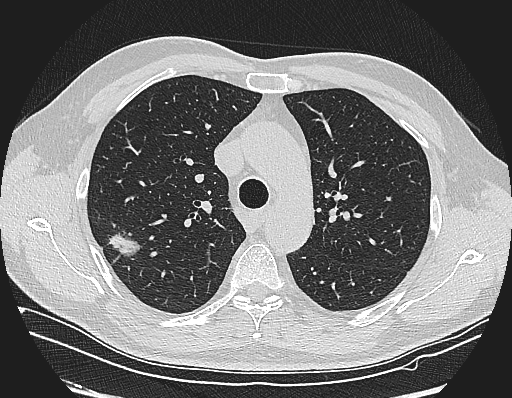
CT of the chest, transverse slice at the level of the upper lung zones, lung window settings.
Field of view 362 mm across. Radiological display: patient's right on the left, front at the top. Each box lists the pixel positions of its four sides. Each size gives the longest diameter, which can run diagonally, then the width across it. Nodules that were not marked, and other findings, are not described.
FINDINGS: There is a solid nodule in the upper zone of the right lung, measuring about 2.3 x 1.3 cm. Location on the image: left=110, top=235, right=140, bottom=256.